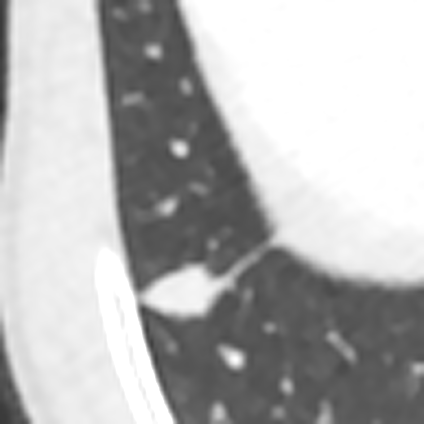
Chest CT, series of three magnified axial images, cranial to caudal, lung window settings.
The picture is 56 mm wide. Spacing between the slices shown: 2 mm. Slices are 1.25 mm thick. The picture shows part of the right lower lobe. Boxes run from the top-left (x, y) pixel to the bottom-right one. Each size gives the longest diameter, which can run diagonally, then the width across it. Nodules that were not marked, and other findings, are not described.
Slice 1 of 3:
This slice shows a solid nodule of about 1.0 x 0.7 cm in the right lower lobe, against the costal pleura. It is dense throughout, with no ground-glass part. Its bounding box is (144, 267) to (213, 318).
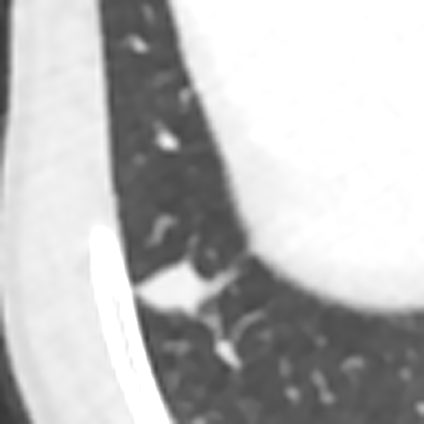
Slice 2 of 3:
There is a solid nodule in the right lower lobe, in contact with the chest wall pleura, measuring about 1.0 x 0.7 cm. Its bounding box is (140, 271) to (209, 318).
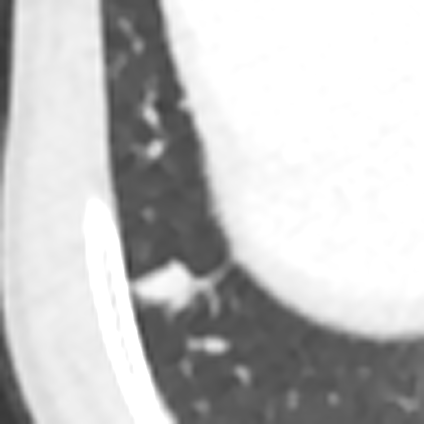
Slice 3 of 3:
This slice shows a solid nodule of about 0.8 x 0.5 cm in the right lower lobe. It lies within (140, 267) to (196, 305).
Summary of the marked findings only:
Solid nodule in the right lower lobe, up to 1.0 cm on these images.